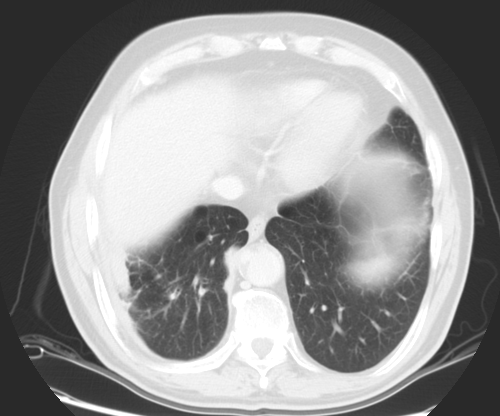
CT of the lungs, contrast-enhanced, transverse slice, lung window.
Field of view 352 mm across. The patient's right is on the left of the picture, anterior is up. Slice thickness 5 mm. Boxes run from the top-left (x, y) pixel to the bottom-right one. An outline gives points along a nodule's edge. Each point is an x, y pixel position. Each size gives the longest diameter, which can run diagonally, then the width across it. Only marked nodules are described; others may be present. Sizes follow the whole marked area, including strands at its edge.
At least two lesions are seen on this slice. (1) Lesion, 34 by 13 mm, in the right lower lobe, within (109, 250) to (130, 297). (2) Elongated, band-like lesion, 36 by 10 mm, in the right lower lobe, outline 234,245 228,246 223,254 223,265 227,272 223,288 225,294 228,296 230,294 231,280 233,277 233,262 238,249 238,246.